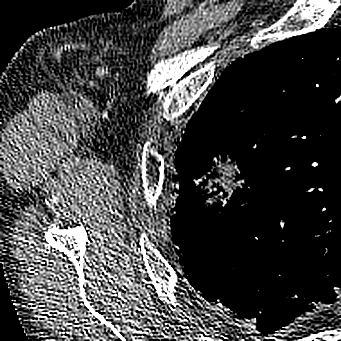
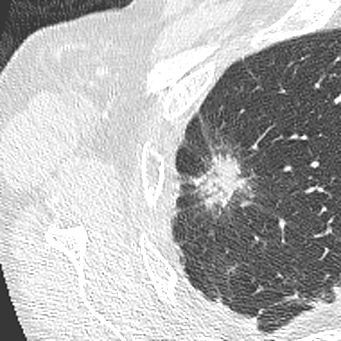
CT of the lungs, magnified axial slice, shown in a soft-tissue window and a lung window.
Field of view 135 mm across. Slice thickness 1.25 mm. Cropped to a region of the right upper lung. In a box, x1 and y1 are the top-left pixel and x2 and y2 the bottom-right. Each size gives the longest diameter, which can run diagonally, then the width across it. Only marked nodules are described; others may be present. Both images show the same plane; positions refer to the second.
FINDINGS: There is a pulmonary nodule in the right upper zone, peripheral, measuring about 2.5 x 1.8 cm. Its bounding box is x1=197 y1=153 x2=245 y2=211.
IMPRESSION: Right upper zone: pulmonary nodule, 2.5 cm.